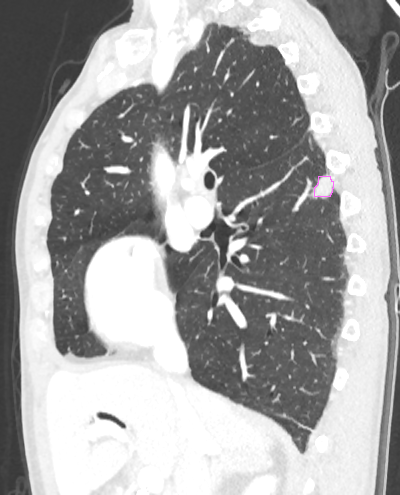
CT of the chest with intravenous contrast, sagittal reformatted image, lung window (level -600, width 1500 HU).
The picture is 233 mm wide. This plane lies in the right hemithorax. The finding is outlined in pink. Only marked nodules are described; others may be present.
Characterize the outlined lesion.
A solid nodule is seen in the right lung, posteriorly; it measures about 1.4 x 1.1 cm on this plane.
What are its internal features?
It is of uniform soft-tissue density and hides the vessels within it.